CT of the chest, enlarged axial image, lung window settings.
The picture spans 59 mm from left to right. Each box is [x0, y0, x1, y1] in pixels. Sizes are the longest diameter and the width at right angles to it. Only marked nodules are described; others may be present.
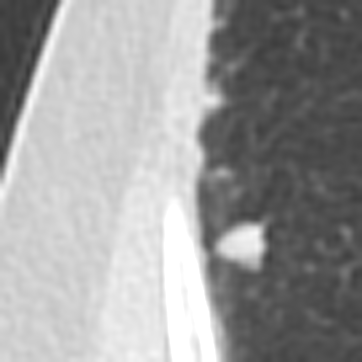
Findings: This slice shows a solid nodule of about 6 by 4 mm in the lung. It lies within [224, 229, 260, 255].